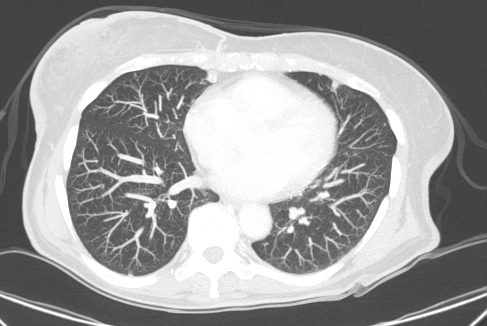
Chest CT, axial MIP over 12 mm, lung window settings.
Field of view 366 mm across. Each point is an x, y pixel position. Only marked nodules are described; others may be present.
Findings: There are two pulmonary nodules on this projection. (1) Solid pulmonary nodule, 13 by 12 mm, in the right lung, anteriorly, at (213, 76). (2) Pulmonary nodule, 10 by 8 mm, in the lower zone of the left lung, anterior, at (335, 85).
Impression: Two pulmonary nodules, one in each lung, the largest 13 mm on this projection.